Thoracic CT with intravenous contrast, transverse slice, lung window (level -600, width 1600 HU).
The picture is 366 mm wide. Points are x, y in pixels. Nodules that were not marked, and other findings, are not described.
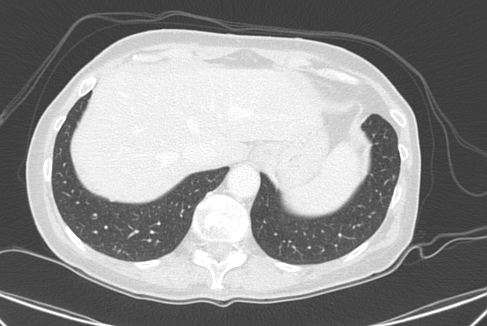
{"findings": "A nodule is seen in the left basal lung; it measures about 5 x 2 mm on this slice.", "position": "(394, 176)."}